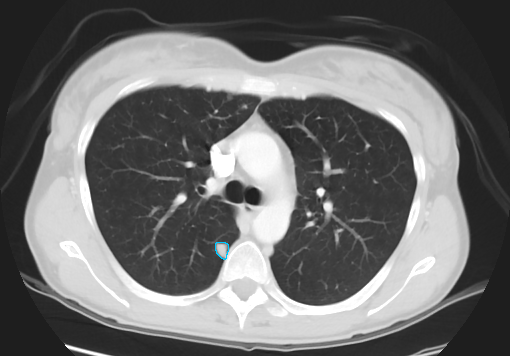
Chest CT, contrast-enhanced, transverse slice, lung window.
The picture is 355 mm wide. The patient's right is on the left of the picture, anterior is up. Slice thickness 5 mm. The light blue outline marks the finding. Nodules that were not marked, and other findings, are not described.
- Findings: An ovoid solid lung nodule is seen in the right lung, posterior; it measures about 12 by 9 mm on this slice.
- Appearance: It is of uniform soft-tissue density and hides the vessels within it.
- Impression: Right lung: solid lung nodule, 12 mm.